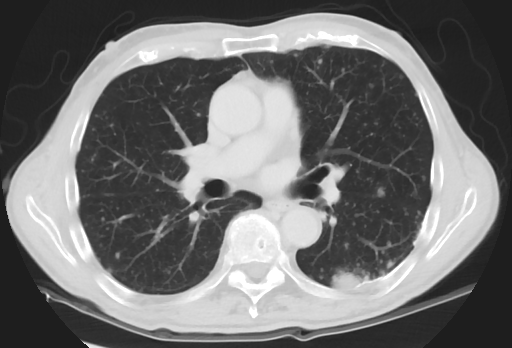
Chest CT, contrast-enhanced, series of six axial images, cranial to caudal, lung window.
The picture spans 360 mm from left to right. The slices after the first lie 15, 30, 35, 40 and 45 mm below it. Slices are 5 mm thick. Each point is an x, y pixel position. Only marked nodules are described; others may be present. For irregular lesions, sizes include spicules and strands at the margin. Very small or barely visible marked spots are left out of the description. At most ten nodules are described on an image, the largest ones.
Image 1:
This slice shows many lesions. (1) 0.7 x 0.4 cm nodule in the mid zone of the right lung, posteriorly, peripheral, at (118, 257). (2) Nodule, 0.4 x 0.3 cm, in the right mid zone, anterior, at (199, 115). (3) Nodule, 0.4 x 0.4 cm, in the mid zone of the left lung, anterior, at (295, 54). (4) Nodule, 0.4 x 0.3 cm, in the mid zone of the left lung, anteriorly, close to the pleura, at (321, 59). (5) 3.1 x 1.7 cm lesion in the left mid lung, posterior, in contact with the chest wall pleura, at (344, 279). (6) 0.4 x 0.4 cm nodule in the mid zone of the left lung, anteriorly, surrounded by aerated lung, at (372, 87). (7) 0.7 x 0.6 cm nodule in the left mid lung, at (381, 192). (8) 0.4 x 0.3 cm nodule in the left mid zone, posteriorly, in contact with the chest wall pleura, at (381, 261). (9) Nodule, 0.4 x 0.3 cm, in the left mid zone, posterior, at (383, 251). (10) Nodule, 0.7 x 0.5 cm, in the left mid lung, posterior, in contact with the chest wall pleura, at (390, 264).
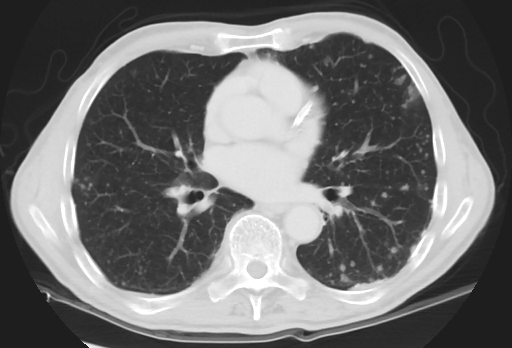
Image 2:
This slice shows many nodules. (1) 1.4 x 1.1 cm cluster of touching nodules or irregular nodule in the right lung, at (77, 181). (2) 0.4 x 0.3 cm nodule in the left mid zone, anterior, at (312, 46). (3) 0.6 x 0.6 cm nodule in the left lung, anteriorly, at (327, 60). (4) 0.7 x 0.5 cm cluster of touching nodules or irregular nodule in the left lung, posteriorly, close to the pleura, at (343, 269). (5) Nodule, 0.5 x 0.4 cm, in the left lung, posterior, peripheral, at (380, 268). (6) 0.5 x 0.4 cm nodule in the left lung, away from the chest wall, at (383, 195). (7) Nodule, 1.0 x 0.7 cm, in the left lung, anteriorly, at (399, 81). (8) 0.6 x 0.4 cm nodule in the left lung, away from the chest wall, at (406, 187). (9) Irregular nodule or cluster of touching nodules, 1.9 x 1.0 cm, in the left lung, at (414, 93). (10) 1.5 x 0.4 cm elongated, band-like lesion in the left lung, against the costal pleura, at (427, 139).
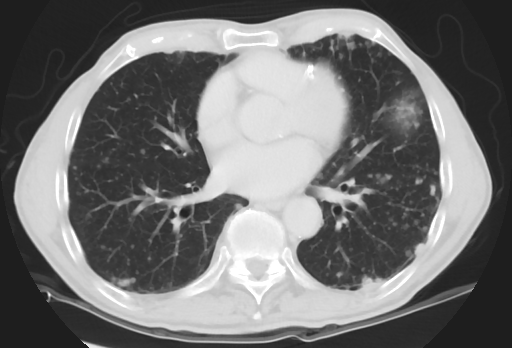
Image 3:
Numerous pulmonary lesions are seen on this slice. (1) Irregular nodule or cluster of touching nodules, 0.6 x 0.5 cm, in the lower zone of the right lung, surrounded by aerated lung, at (107, 160). (2) 1.8 x 0.9 cm nodule in the right lower zone, posterior, abutting the pleura, at (125, 283). (3) 2.6 x 1.4 cm irregular nodule or cluster of touching nodules in the left lung, anterior, against the costal pleura, at (350, 46). (4) Solid lesion, 1.6 x 1.0 cm, in the left lung, posteriorly, at (367, 281). (5) Nodule, 1.3 x 0.9 cm, in the lower zone of the left lung, surrounded by aerated lung, at (388, 178). (6) 3.4 x 2.6 cm mass in the left lung, against the costal pleura, at (405, 113). (7) 1.5 x 0.9 cm irregular nodule or cluster of touching nodules in the basal zone of the left lung, posteriorly, at (418, 246). (8) 0.9 x 0.5 cm nodule in the lower zone of the left lung, at (418, 181). (9) 0.6 x 0.5 cm cluster of touching nodules or irregular nodule in the left lung, posteriorly, against the costal pleura, at (416, 223). (10) 0.9 x 0.6 cm nodule in the lower zone of the left lung, at (432, 187).
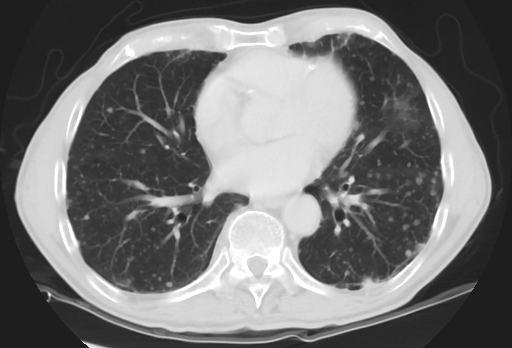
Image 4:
Numerous pulmonary nodules are seen on this slice. (1) Nodule, 0.5 x 0.5 cm, in the right lower zone, anteriorly, at (110, 109). (2) 0.5 x 0.4 cm nodule in the right lower zone, posterior, at (169, 284). (3) Solid lesion, 1.4 x 0.8 cm, in the left lung, posterior, at (370, 283). (4) Nodule, 0.5 x 0.5 cm, in the lower zone of the left lung, at (378, 175). (5) 0.6 x 0.4 cm nodule in the lower zone of the left lung, posterior, at (406, 227). (6) 0.9 x 0.5 cm nodule in the left lower zone, surrounded by aerated lung, at (409, 182). (7) Nodule, 0.9 x 0.5 cm, in the lower zone of the left lung, away from the chest wall, at (410, 193). (8) 0.5 x 0.4 cm nodule in the left lung, posteriorly, at (417, 222). (9) 1.1 x 0.6 cm nodule in the left lower zone, in contact with the chest wall pleura, at (422, 175). (10) Band-like opacity, 2.2 x 0.6 cm, in the lower zone of the left lung, abutting the pleura, at (433, 183).
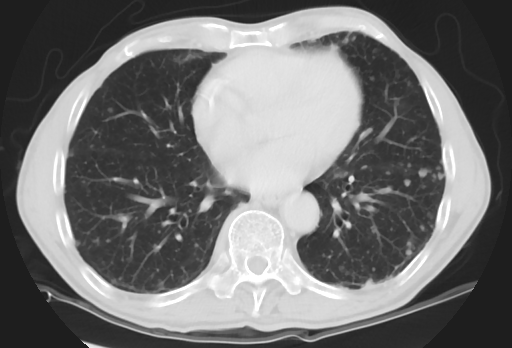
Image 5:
This slice shows at least 11 nodules. (1) Irregular nodule or cluster of touching nodules, 1.4 x 0.6 cm, in the left lower zone, anteriorly, at (345, 42). (2) Nodule, 0.5 x 0.3 cm, in the left lower lung, anteriorly, subpleural, at (354, 40). (3) Solid lesion, 0.6 x 0.4 cm, in the left lung, posteriorly, at (370, 282). (4) Nodule, 0.3 x 0.3 cm, in the lower zone of the left lung, at (387, 173). (5) Nodule, 0.4 x 0.4 cm, in the lower zone of the left lung, surrounded by aerated lung, at (402, 164). (6) 0.6 x 0.5 cm nodule in the lower zone of the left lung, surrounded by aerated lung, at (407, 183). (7) Nodule, 0.4 x 0.3 cm, in the lower zone of the left lung, surrounded by aerated lung, at (410, 164). (8) 0.6 x 0.4 cm nodule in the lower zone of the left lung, posterior, close to the pleura, at (422, 227). (9) Nodule, 0.8 x 0.6 cm, in the left lower zone, at (424, 172). (10) Irregular nodule or cluster of touching nodules, 0.9 x 0.7 cm, in the left lower lung, at (439, 176).
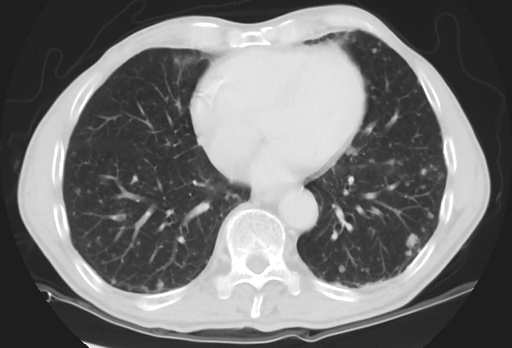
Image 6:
This slice shows many nodules. (1) 0.6 x 0.4 cm nodule in the right lower zone, subpleural, at (78, 190). (2) 0.6 x 0.4 cm nodule in the lower zone of the right lung, posterior, against the costal pleura, at (113, 280). (3) 0.6 x 0.4 cm nodule in the right lower zone, posterior, at (142, 287). (4) 0.7 x 0.5 cm nodule in the right lower lung, posteriorly, at (159, 284). (5) 0.6 x 0.6 cm nodule in the left lower zone, posteriorly, peripheral, at (342, 268). (6) Nodule, 0.6 x 0.4 cm, in the left lower lung, posteriorly, close to the pleura, at (367, 270). (7) Irregular nodule or cluster of touching nodules, 1.7 x 1.0 cm, in the left basal zone, posterior, at (413, 240). (8) Nodule, 0.6 x 0.5 cm, in the lower zone of the left lung, at (424, 172). (9) 0.6 x 0.5 cm nodule in the lower zone of the left lung, posterior, at (429, 215). (10) Nodule, 0.7 x 0.4 cm, in the left lower zone, at (433, 167).
IMPRESSION: These slices show multiple lesions in both lungs.